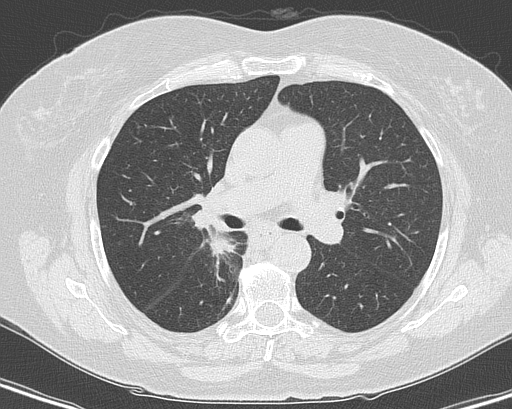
Chest CT, an overview slice, then enlarged views.
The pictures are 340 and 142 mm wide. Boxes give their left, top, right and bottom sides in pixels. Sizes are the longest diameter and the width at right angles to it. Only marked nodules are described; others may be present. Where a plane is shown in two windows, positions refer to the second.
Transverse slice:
A solid lung nodule is seen in the mid zone of the right lung, abutting the mediastinal or hilar structures; it measures about 22 x 18 mm on this slice. It lies within left=208, top=228, right=236, bottom=256.
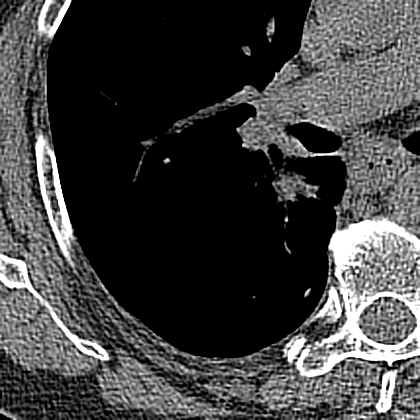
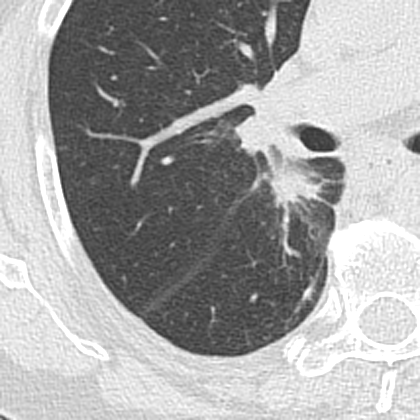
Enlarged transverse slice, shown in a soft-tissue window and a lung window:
This slice shows a solid lung nodule of about 22 x 18 mm in the right mid zone, abutting the mediastinal or hilar structures. Location on the image: left=267, top=151, right=323, bottom=207.
Impression: Solid lung nodule in the right mid lung, up to 22 mm on these images.